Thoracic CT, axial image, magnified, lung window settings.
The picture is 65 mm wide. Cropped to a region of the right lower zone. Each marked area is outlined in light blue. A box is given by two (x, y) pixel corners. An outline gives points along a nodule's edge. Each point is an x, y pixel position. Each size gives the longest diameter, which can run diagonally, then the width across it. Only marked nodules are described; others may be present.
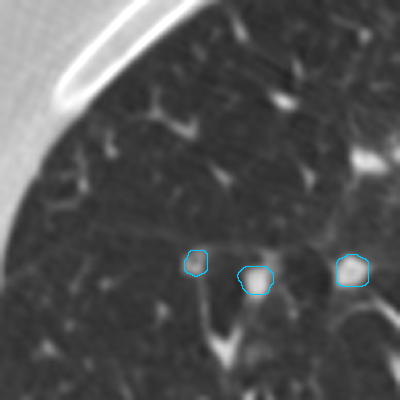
FINDINGS: Three nodules are seen on this slice. (1) 4 mm nodule in the right lung, within (186, 252)-(205, 274). (2) Solid nodule, 5 mm, in the lower zone of the right lung, within (239, 268)-(271, 292). (3) Nodule, 6 mm, in the right lung, outline (339, 261) (340, 283) (366, 281) (364, 260) (348, 256).
IMPRESSION: Three pulmonary nodules, the largest 6 mm on this slice.